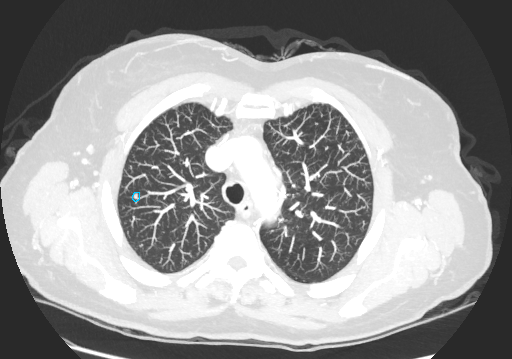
Thoracic CT, contrast-enhanced, axial maximum intensity projection, 8 mm slab, lung window.
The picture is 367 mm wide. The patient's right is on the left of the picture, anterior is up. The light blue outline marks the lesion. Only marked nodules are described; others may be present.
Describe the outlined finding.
A nodule is seen in the right upper lobe; it measures about 0.6 x 0.4 cm on this projection.